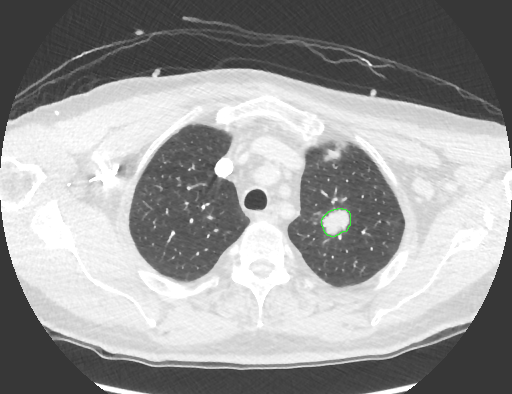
CT of the chest with intravenous contrast, transverse slice, lung window settings.
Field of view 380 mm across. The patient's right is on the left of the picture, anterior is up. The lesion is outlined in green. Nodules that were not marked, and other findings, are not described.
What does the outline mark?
Solid mass in the left apical zone, about 22 x 18 mm.